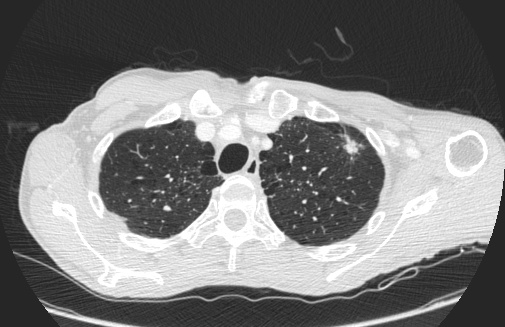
Thoracic CT, three axial slices from top to bottom, lung window.
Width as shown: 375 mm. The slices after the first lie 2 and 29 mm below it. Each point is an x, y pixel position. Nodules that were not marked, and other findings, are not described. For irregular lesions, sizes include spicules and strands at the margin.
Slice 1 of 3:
Irregular solid lung nodule in the left upper lobe, anteriorly, about 1.9 x 1.2 cm. It lies at (351, 147).
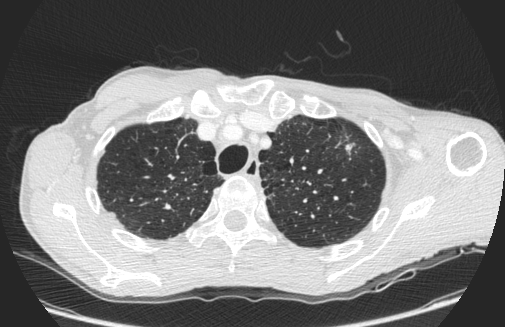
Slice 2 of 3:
It measures about 1.2 x 0.7 cm on this slice. This slice passes near its lower edge. Location on the image: (349, 147).
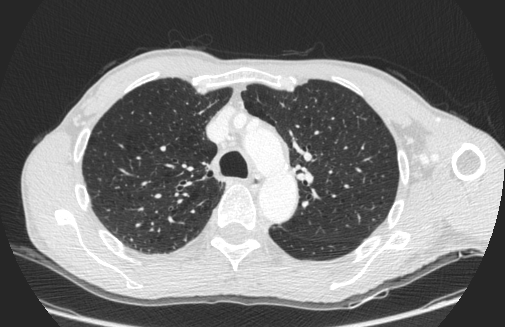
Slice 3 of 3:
No nodule is marked on this slice.
Summary: Solid lung nodule in the left upper lobe, up to 1.9 cm on these images.